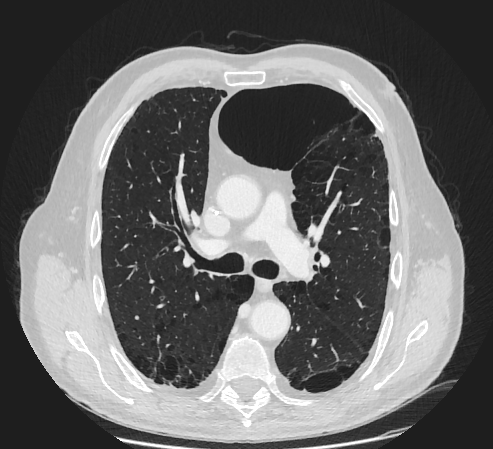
CT of the chest, series of six axial images, cranial to caudal, lung window.
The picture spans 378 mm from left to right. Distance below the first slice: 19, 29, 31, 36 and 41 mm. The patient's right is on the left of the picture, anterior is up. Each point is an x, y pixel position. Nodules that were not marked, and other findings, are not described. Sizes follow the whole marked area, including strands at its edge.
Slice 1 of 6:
There is a nodule in the right lung, posteriorly, surrounded by aerated lung, measuring about 0.5 x 0.4 cm. It lies at (137, 317).
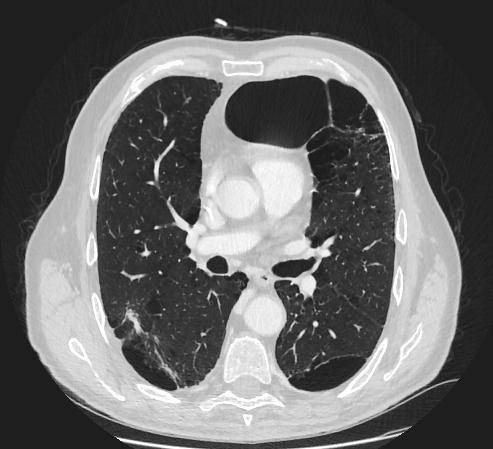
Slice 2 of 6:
A cluster of touching nodules or irregular nodule is seen in the mid zone of the right lung, posterior; it measures about 1.8 x 0.8 cm on this slice. Location on the image: (137, 326).
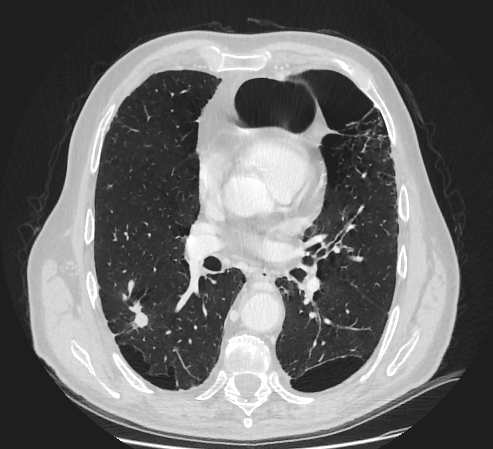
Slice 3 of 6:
This slice shows at least two nodules. (1) Solid nodule, 1.1 x 0.5 cm, in the right mid lung, posteriorly, subpleural, at (131, 284). (2) 2.3 x 1.6 cm cluster of touching nodules or irregular nodule in the right mid zone, posterior, peripheral, at (141, 320).
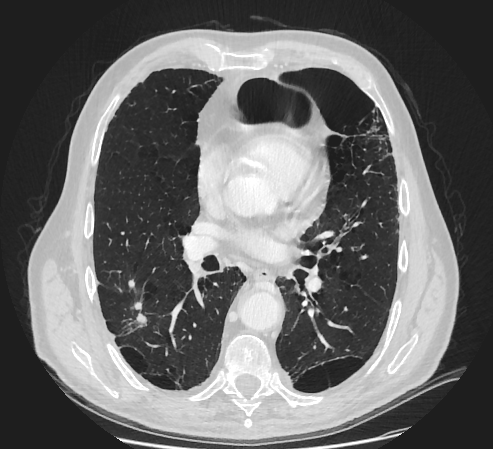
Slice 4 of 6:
There are three pulmonary nodules on this slice. (1) 0.6 x 0.6 cm solid nodule in the mid zone of the right lung, posterior, at (132, 284). (2) Solid nodule, 0.7 x 0.6 cm, in the right mid zone, posteriorly, at (138, 306). (3) 1.0 x 0.8 cm solid nodule in the mid zone of the right lung, posterior, at (141, 319).
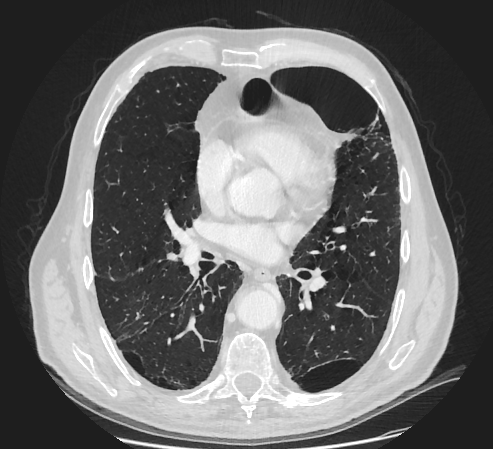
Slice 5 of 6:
A solid lesion is seen in the right mid lung; it measures about 0.7 x 0.6 cm on this slice. Location on the image: (173, 257).
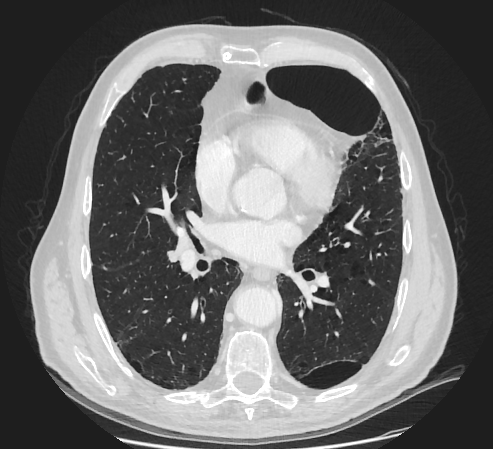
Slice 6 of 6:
A solid lesion is seen in the mid zone of the right lung, abutting the mediastinal or hilar structures; it measures about 0.9 x 0.6 cm on this slice. Position: (172, 256).
Conclusion: These slices show multiple nodules in the right lung.